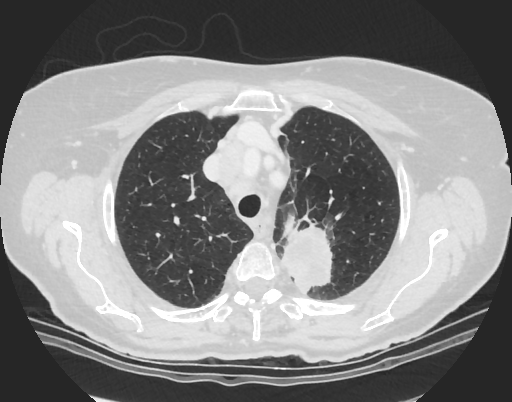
Chest CT, contrast-enhanced, an overview slice, then enlarged views.
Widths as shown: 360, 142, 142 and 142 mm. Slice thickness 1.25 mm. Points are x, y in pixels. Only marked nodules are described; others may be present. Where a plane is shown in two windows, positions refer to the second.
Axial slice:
There is a solid mass in the left upper lung, posteriorly, against the mediastinum or hilum, measuring about 49 x 35 mm. It lies at (307, 258).
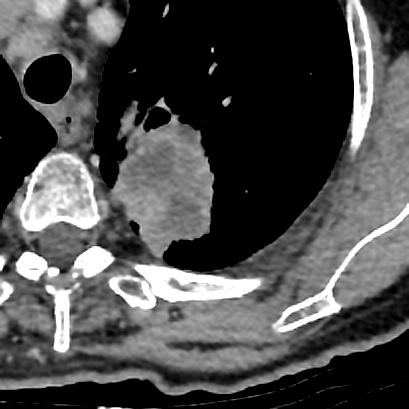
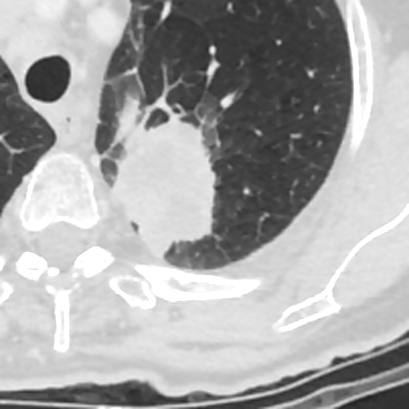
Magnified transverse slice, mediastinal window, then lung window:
At this level it is about 49 x 35 mm. It is of uniform soft-tissue density and hides the vessels within it. It is of soft-tissue attenuation, about 60 HU.
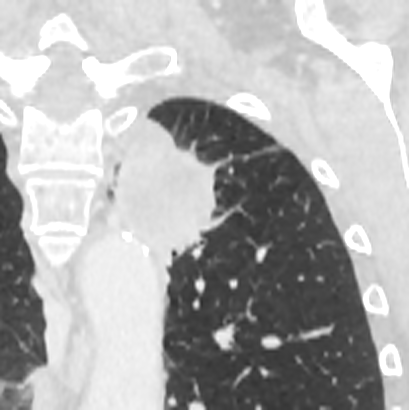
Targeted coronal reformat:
At this level it is about 51 x 36 mm.
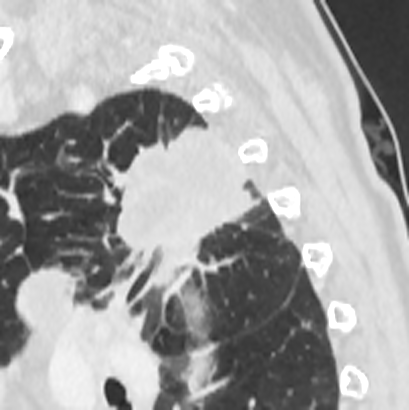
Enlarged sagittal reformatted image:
The mass measures about 50 x 48 mm here.
Summary: Solid mass in the upper zone of the left lung. It is 49 x 35 mm at its widest and spans 51 mm craniocaudally.